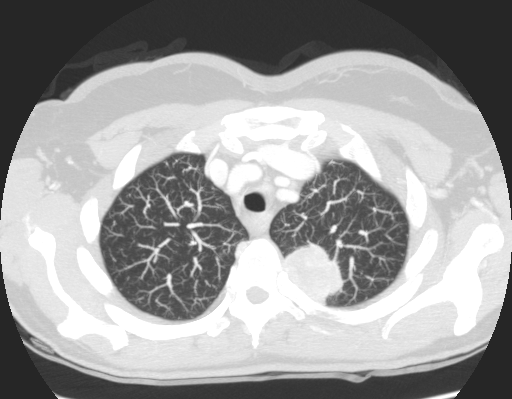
CT of the chest, axial maximum intensity projection, 11 mm slab, lung window.
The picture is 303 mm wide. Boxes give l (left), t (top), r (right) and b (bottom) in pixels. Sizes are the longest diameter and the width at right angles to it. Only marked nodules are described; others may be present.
Findings: Solid mass in the upper zone of the left lung, posterior, about 42 by 36 mm. Its bounding box is l=280, t=242, r=344, b=310.
IMPRESSION: Solid mass in the upper zone of the left lung, 42 mm.